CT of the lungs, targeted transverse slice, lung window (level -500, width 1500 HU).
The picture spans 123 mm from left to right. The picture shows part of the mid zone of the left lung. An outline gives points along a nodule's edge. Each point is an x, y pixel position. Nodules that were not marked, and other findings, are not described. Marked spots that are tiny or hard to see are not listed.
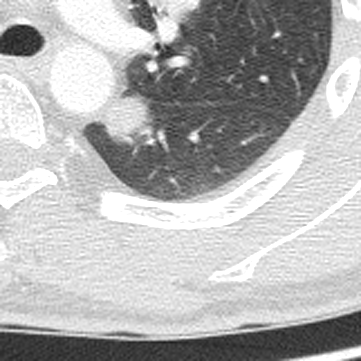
This slice shows a solid nodule of about 18 by 11 mm in the mid zone of the left lung. Outline: (149, 102) (118, 102) (110, 113) (105, 127) (106, 134) (127, 134) (149, 117).